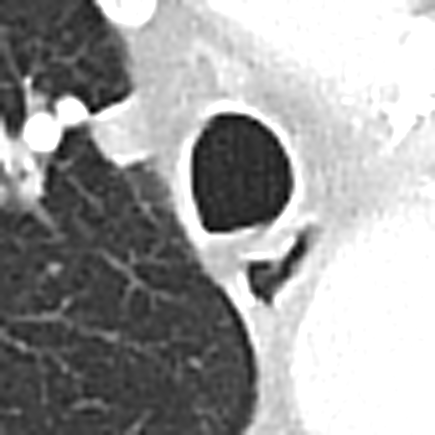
Chest CT, enlarged axial slice, lung window.
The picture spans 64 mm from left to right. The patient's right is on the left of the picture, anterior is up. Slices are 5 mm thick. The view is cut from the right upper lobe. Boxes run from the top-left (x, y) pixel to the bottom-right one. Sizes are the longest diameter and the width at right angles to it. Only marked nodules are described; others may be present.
On this image: A pulmonary nodule is seen in the right upper lobe, abutting the mediastinal or hilar structures; it measures about 1.1 x 0.9 cm on this slice. Location on the image: (94, 101) to (149, 170).